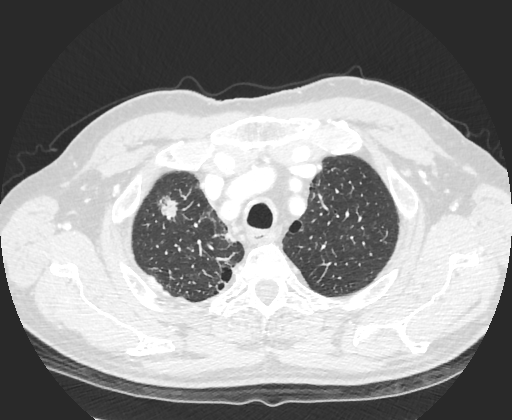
Thoracic CT, contrast-enhanced, transverse slice, lung window.
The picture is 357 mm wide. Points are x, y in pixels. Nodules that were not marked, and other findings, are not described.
- Findings: Irregularly shaped solid lung nodule in the right apical zone, anterior, about 1.3 x 1.0 cm.
- Appearance: It is of uniform soft-tissue density and hides the vessels within it.
- Position: (170, 210).
- Impression: Solid lung nodule in the right apical lung, 1.3 cm.